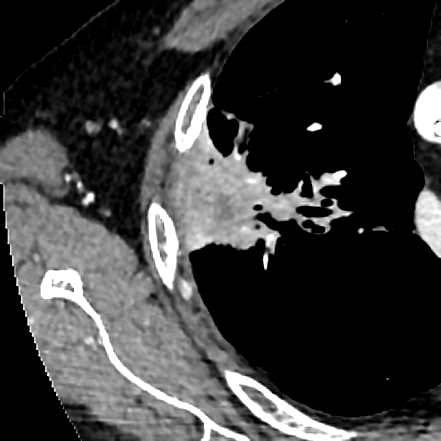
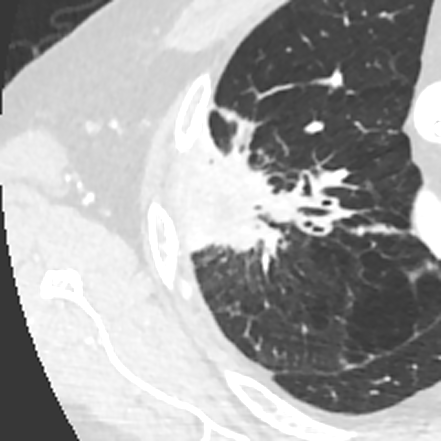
Chest CT, multiplanar views of a mass.
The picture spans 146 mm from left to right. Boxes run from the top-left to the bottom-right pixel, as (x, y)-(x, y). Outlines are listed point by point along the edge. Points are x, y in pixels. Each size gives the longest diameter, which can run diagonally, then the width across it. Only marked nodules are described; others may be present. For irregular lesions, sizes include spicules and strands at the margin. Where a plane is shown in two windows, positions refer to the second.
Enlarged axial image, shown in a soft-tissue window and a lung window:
A solid mass is seen in the lung, against the costal pleura; it measures about 58 x 56 mm on this slice. A small air space lies inside it, an air bronchogram or a cavity. Its bounding box is (185, 108)-(347, 272).
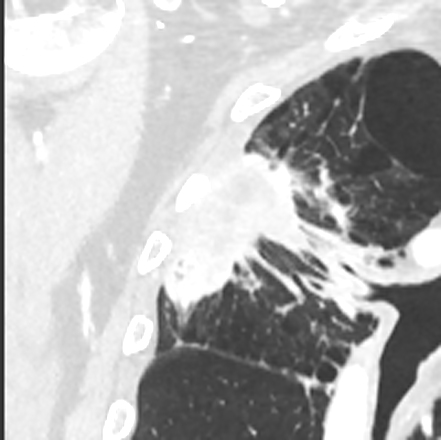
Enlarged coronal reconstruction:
At this level it is about 62 x 43 mm. Its edge follows (290, 163) (243, 155) (211, 215) (193, 221) (167, 297) (188, 306) (223, 291) (235, 263) (260, 257) (264, 243) (300, 251) (343, 242) (298, 214) (307, 187).
Conclusion: Solid mass in the lung. It has a volume of about 39 mL and a craniocaudal extent of 59 mm.